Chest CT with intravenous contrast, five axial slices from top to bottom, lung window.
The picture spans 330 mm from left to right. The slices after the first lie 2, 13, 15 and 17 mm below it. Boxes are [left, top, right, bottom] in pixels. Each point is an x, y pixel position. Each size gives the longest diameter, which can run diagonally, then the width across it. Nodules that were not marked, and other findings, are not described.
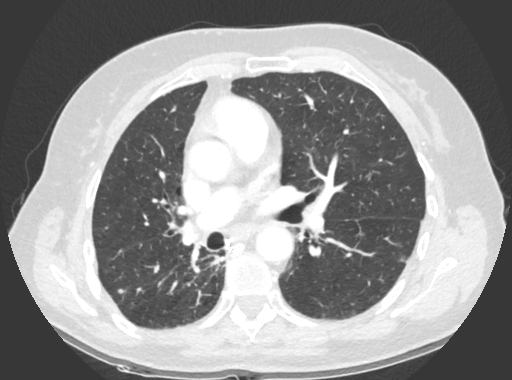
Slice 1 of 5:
A nodule is seen in the right mid zone, posteriorly, peripheral; it measures about 5 mm on this slice. Its bounding box is [118, 289, 125, 294].
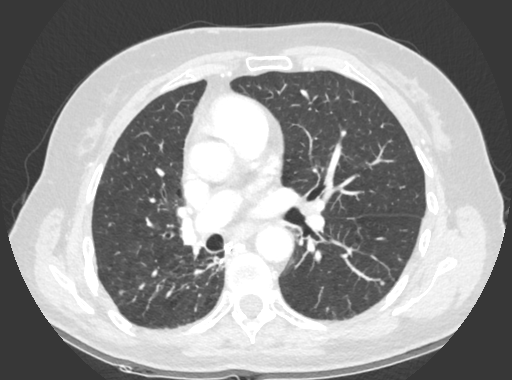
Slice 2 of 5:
Nodule in the mid zone of the right lung, posteriorly, about 4 mm. Position: (122, 291).
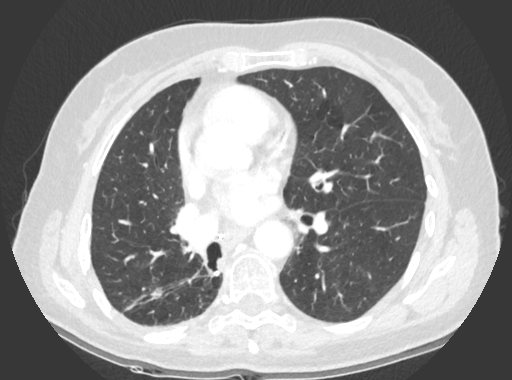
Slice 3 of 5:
This slice shows a solid nodule of about 9 x 7 mm in the right lung, posteriorly. Position: [151, 287, 162, 298].
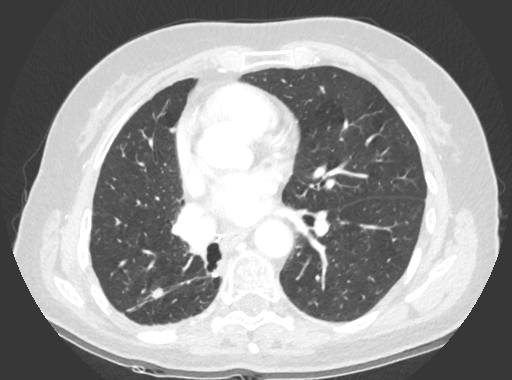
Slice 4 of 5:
There are two pulmonary nodules on this slice. (1) 8 mm solid nodule in the right lung, posteriorly, within [153, 288, 162, 298]. (2) 5 mm nodule in the right lung, anterior, within [168, 127, 175, 133].
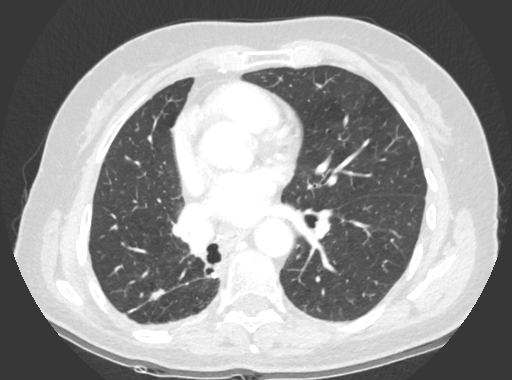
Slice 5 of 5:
There is a solid nodule in the right lung, posteriorly, measuring about 12 x 6 mm. Position: [149, 289, 165, 301].
IMPRESSION: Multiple pulmonary nodules in the right lung.